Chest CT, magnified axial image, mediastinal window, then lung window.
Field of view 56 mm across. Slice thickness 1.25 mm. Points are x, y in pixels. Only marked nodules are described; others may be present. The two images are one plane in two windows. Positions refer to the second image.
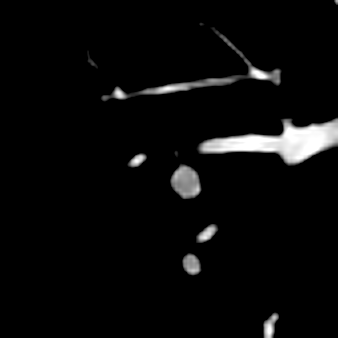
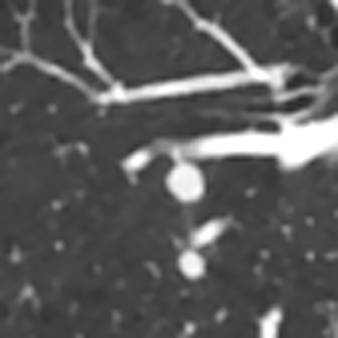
Description: This slice shows a solid nodule of about 7 mm in the lung, surrounded by aerated lung. It is dense throughout, with no ground-glass part. It lies at (185, 185).
Impression: Solid nodule in the lung, 7 mm.